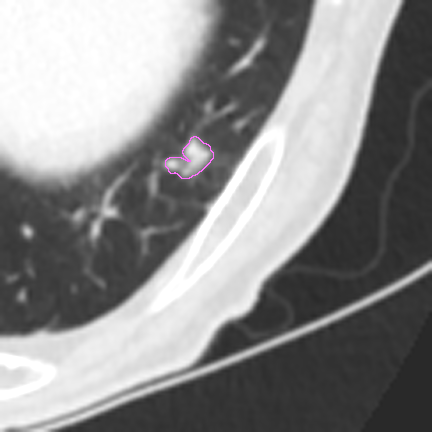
Thoracic CT, targeted transverse slice, lung window (level -550, width 1400 HU).
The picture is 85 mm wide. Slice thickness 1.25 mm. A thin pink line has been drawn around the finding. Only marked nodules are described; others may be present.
{"findings": "Irregular nodule or cluster of touching nodules in the lung, about 9 by 7 mm."}